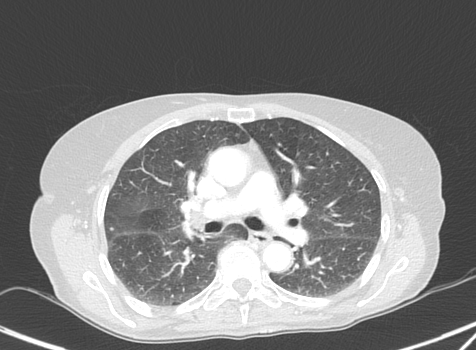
CT of the lungs, contrast-enhanced, transverse slice through the mid lungs, lung window (level -600, width 1600 HU).
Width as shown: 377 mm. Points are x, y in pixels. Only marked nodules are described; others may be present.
FINDINGS: There is a nodule in the right mid zone, measuring about 4 mm. Location on the image: (112, 229).